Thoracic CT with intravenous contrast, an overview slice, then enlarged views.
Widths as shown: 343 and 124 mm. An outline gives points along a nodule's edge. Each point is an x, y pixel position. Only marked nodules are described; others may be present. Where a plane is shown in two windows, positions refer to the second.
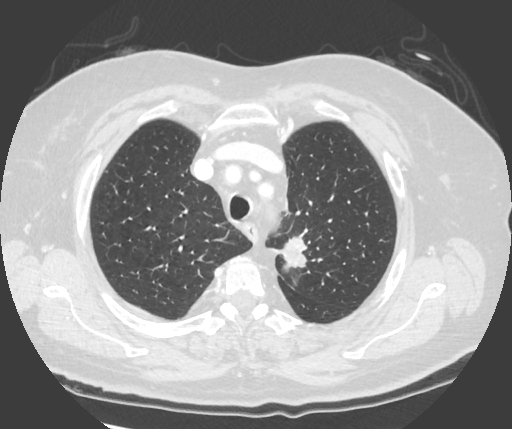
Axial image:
There is a solid nodule in the left upper zone, measuring about 25 by 20 mm. Its edge follows (301, 237) (295, 237) (289, 240) (283, 249) (280, 250) (280, 253) (286, 262) (286, 270) (291, 267) (296, 268) (305, 266) (307, 261) (302, 253) (306, 250) (307, 246) (303, 242).
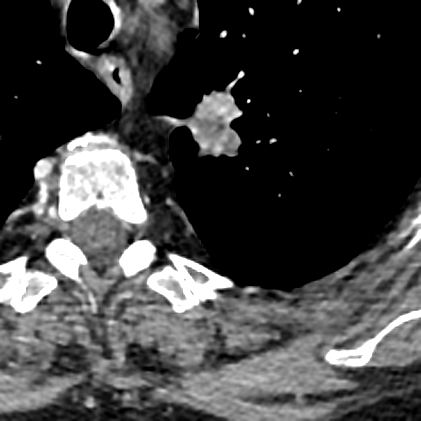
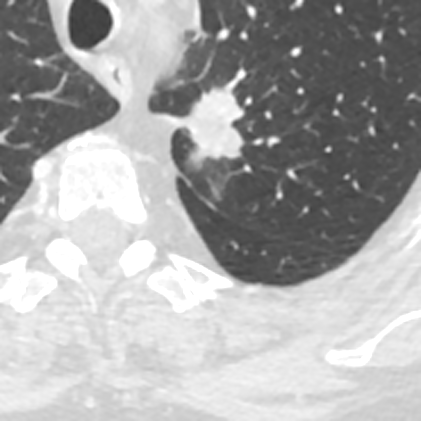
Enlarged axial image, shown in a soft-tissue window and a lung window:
At this level it is about 25 by 20 mm. On the soft-tissue window it remains visible, about 70 HU. Its outline runs through (230, 89) (217, 89) (203, 96) (189, 116) (182, 119) (182, 125) (196, 147) (193, 155) (196, 165) (209, 158) (218, 161) (240, 155) (244, 143) (233, 127) (242, 119) (245, 111).
Impression: Solid nodule in the upper zone of the left lung, up to 25 mm on these images.